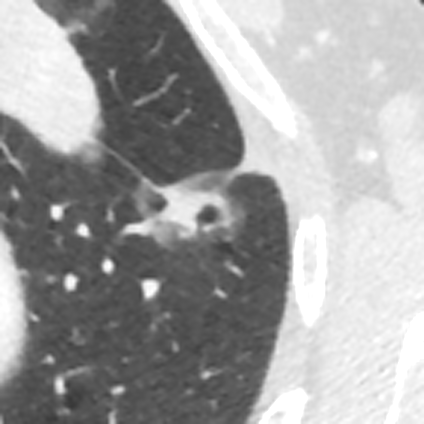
CT of the chest, enlarged axial image, lung window (level -600, width 1500 HU).
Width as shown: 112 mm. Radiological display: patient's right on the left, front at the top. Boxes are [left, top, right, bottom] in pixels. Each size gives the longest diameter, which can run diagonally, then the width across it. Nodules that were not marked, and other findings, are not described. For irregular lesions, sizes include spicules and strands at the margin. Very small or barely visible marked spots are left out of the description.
FINDINGS: Solid nodule in the lung, about 16 by 14 mm. Its bounding box is [161, 188, 216, 232].